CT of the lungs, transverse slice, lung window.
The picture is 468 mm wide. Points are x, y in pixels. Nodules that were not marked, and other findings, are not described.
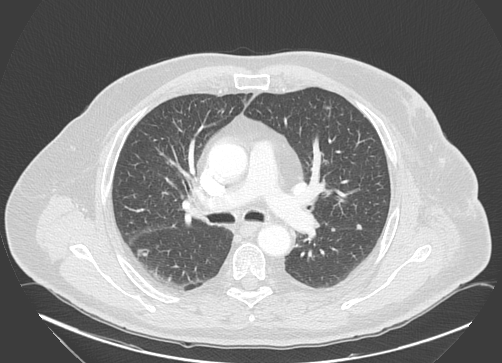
Description: This slice shows three pulmonary nodules. (1) 6 x 4 mm solid nodule in the right mid lung, posterior, at (140, 251). (2) 4 mm nodule in the left mid lung, at (333, 229). (3) Nodule, 5 mm, in the left lung, surrounded by aerated lung, at (359, 226).
IMPRESSION: Three pulmonary nodules in both lungs, the largest 6 mm on this slice.